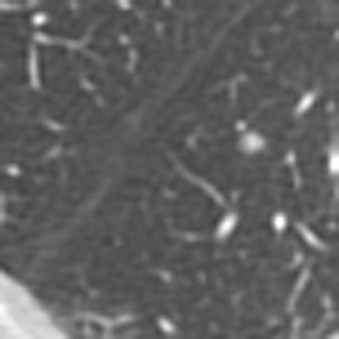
CT of the lungs, targeted axial slice, lung window.
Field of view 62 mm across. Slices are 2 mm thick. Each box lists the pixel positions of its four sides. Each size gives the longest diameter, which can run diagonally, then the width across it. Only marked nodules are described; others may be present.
Nodule in the lung, about 3 mm. It lies within left=245, top=138, right=262, bottom=151.